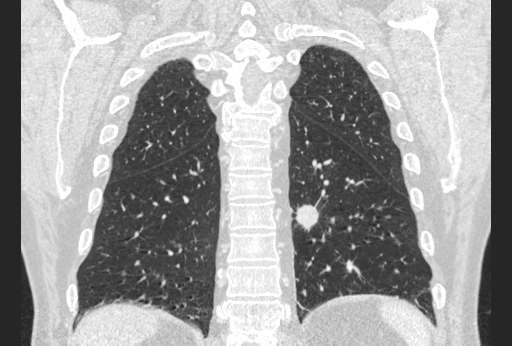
CT of the chest, coronal reformat, lung window (level -500, width 1500 HU).
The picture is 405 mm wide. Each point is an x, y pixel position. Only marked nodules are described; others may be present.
- Findings: There is a rounded solid nodule in the left lung, measuring about 20 x 18 mm.
- Position: (307, 215).